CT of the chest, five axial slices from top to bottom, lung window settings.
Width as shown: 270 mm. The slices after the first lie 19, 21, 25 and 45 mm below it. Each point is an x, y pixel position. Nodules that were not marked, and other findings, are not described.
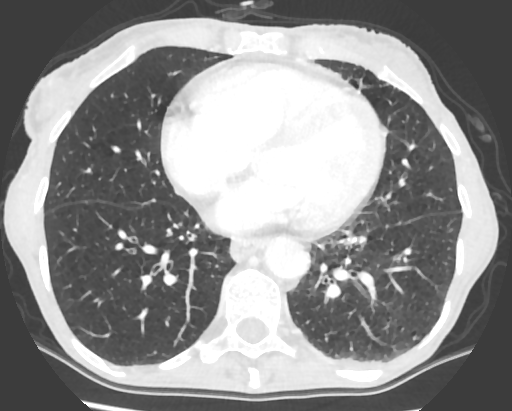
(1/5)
No nodule is marked on this slice.
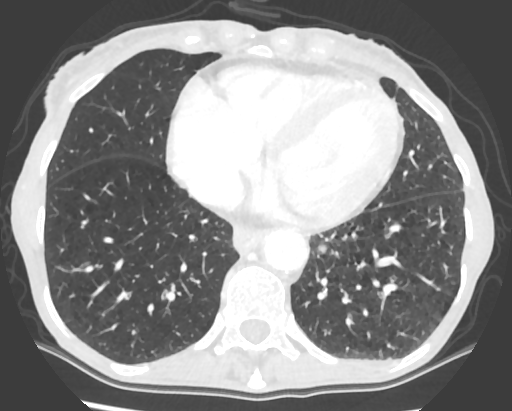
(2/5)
A solid nodule is seen in the left lower lobe; it measures about 0.4 x 0.4 cm on this slice. It is larger on the slices below. Position: (322, 248).
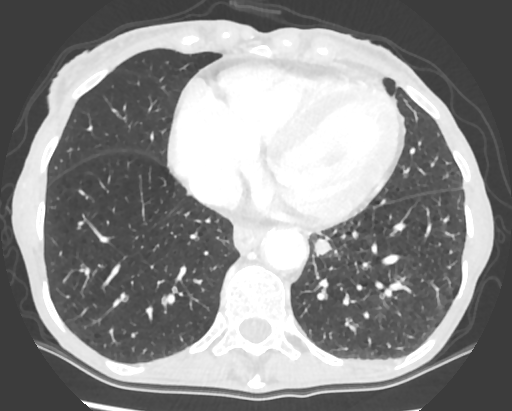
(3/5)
At this level it is about 0.9 x 0.9 cm. It is dense throughout, with no ground-glass part. Position: (322, 247).
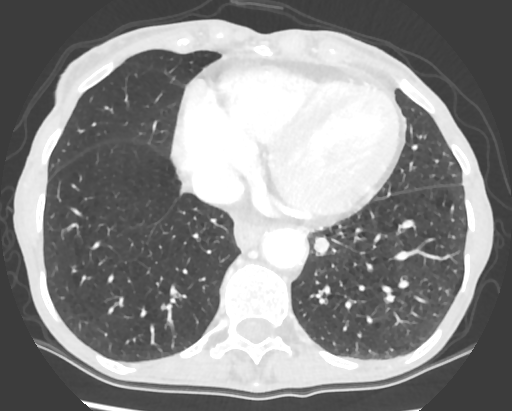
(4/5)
It measures about 0.9 x 0.8 cm on this slice. It lies at (322, 246).
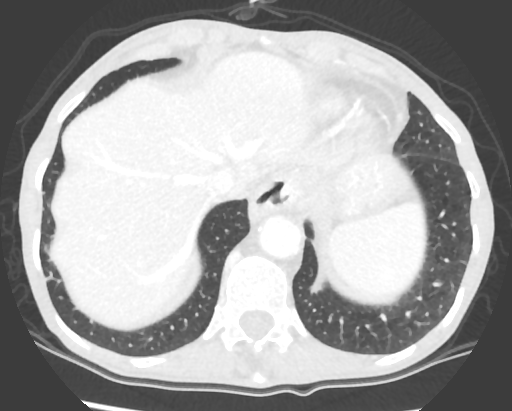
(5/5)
No marked nodule on this slice.
IMPRESSION: Solid nodule in the left lower lobe. It has a volume of about 350 mm³ and a craniocaudal extent of 8 mm.